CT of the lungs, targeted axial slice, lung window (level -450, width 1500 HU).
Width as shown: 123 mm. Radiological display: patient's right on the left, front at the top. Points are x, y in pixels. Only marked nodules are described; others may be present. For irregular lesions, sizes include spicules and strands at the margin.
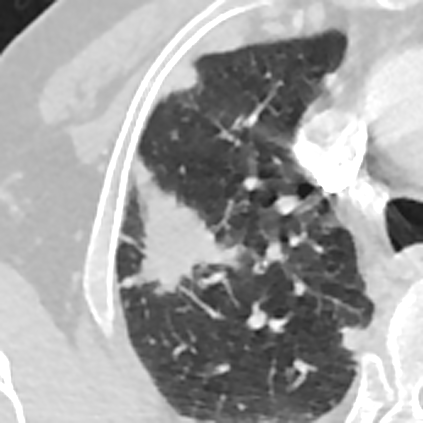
This slice shows at least two lesions. (1) Irregular mass or group of merging nodules, 44 x 33 mm, at (177, 240). (2) 10 x 8 mm solid nodule, at (352, 338).